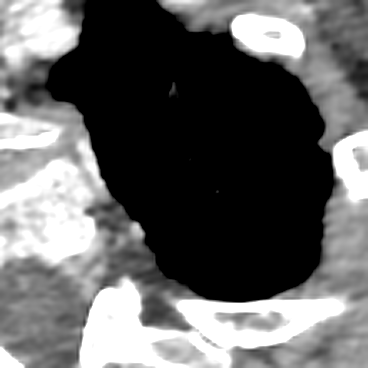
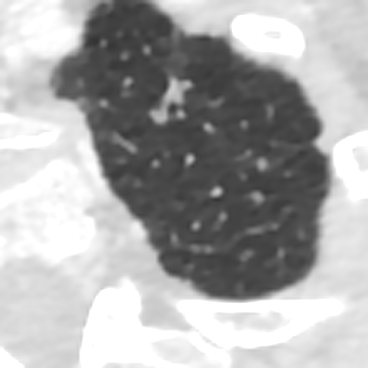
Chest CT, one nodule in several planes.
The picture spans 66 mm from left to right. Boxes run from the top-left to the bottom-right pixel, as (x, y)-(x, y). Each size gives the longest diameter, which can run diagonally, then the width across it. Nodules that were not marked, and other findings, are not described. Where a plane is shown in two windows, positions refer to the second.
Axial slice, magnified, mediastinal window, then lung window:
At least four nodules are seen on this slice. (1) Cluster of touching nodules or irregular nodule, 10 x 5 mm, subpleural, within (151, 77)-(193, 126). (2) 3 mm nodule, within (251, 191)-(263, 206). (3) Nodule, 3 mm, within (258, 157)-(267, 172). (4) 4 x 2 mm nodule, within (315, 135)-(327, 155).
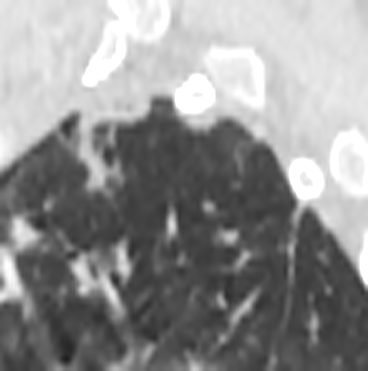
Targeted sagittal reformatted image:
This plane shows two pulmonary nodules. (1) 7 mm subsolid nodule, within (88, 154)-(122, 188). (2) 3 mm nodule, within (223, 231)-(237, 244).
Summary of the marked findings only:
Multiple pulmonary nodules.